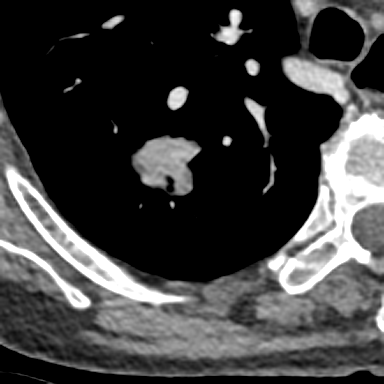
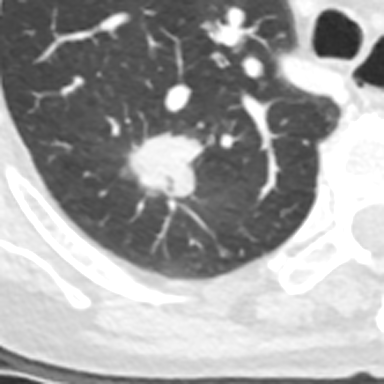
Thoracic CT, multiplanar views of a lung nodule.
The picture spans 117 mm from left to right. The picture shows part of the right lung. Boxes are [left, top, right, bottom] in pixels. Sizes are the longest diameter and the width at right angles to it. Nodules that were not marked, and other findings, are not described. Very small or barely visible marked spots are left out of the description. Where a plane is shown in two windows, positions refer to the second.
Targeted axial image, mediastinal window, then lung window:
Solid lung nodule in the right lung, away from the chest wall, about 2.3 x 2.1 cm. It is of soft-tissue attenuation, about 70 HU. Location on the image: [130, 134, 203, 198].
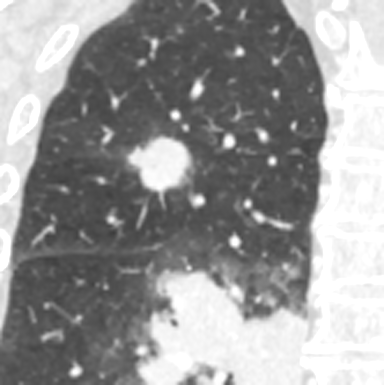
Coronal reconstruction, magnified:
This plane shows a solid lung nodule of about 1.9 x 1.7 cm in the right lung. Its bounding box is [130, 138, 193, 190].
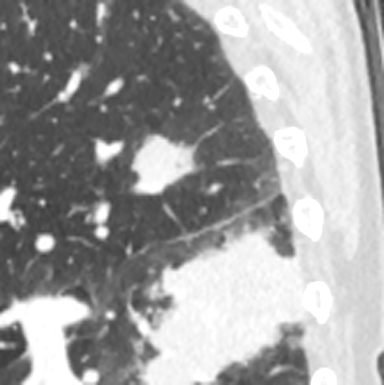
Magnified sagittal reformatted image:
There is a solid lung nodule in the right lung, measuring about 1.8 x 1.6 cm. Position: [133, 138, 193, 183].
Impression: Solid lung nodule in the right lung. It is 2.3 x 2.1 cm at its widest and spans 16 mm craniocaudally.